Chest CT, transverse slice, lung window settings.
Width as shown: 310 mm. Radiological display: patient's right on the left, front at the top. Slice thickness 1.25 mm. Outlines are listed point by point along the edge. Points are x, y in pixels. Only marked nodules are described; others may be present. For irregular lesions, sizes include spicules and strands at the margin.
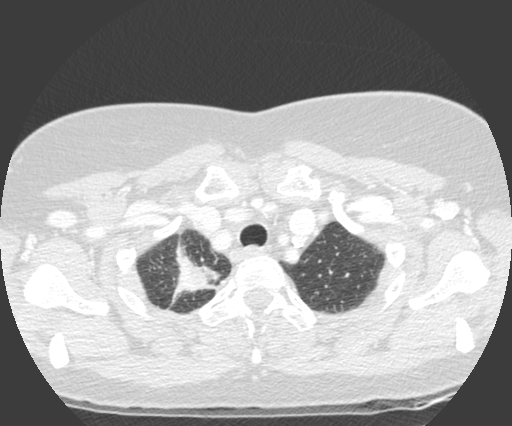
Findings: This slice shows an irregular solid mass of about 32 x 29 mm in the right upper lobe. It is dense throughout, with no ground-glass part. Outline: 178,247 177,260 181,273 174,297 185,288 213,287 206,284 205,274 213,274 212,277 216,278 215,273 206,267 193,267 186,257 181,256.
Conclusion: Right upper lobe: solid mass, 32 mm.